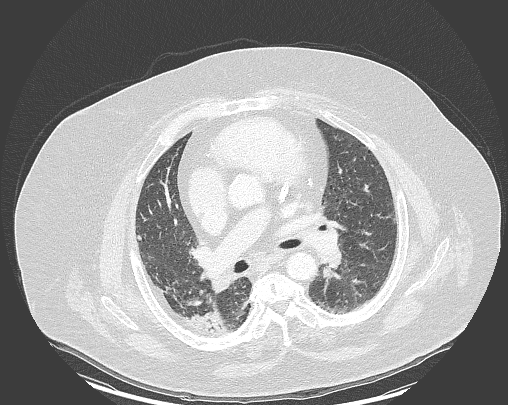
Thoracic CT, contrast-enhanced, axial image, lung window.
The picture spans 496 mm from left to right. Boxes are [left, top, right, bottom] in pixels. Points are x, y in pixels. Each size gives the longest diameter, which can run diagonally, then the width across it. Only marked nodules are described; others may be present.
This slice shows two pulmonary nodules. (1) 7 by 4 mm solid nodule in the mid zone of the right lung, at (139, 237). (2) Solid mass, 9 by 7 mm, in the left lung, posteriorly, within [324, 268, 331, 277].